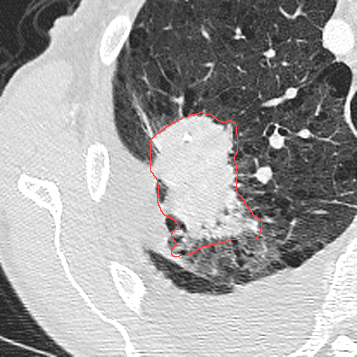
Thoracic CT, axial slice, magnified, lung window settings.
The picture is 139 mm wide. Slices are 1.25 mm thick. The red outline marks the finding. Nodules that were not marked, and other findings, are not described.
Findings: Lobulated or irregular solid mass in the lung, about 5.6 x 5.2 cm.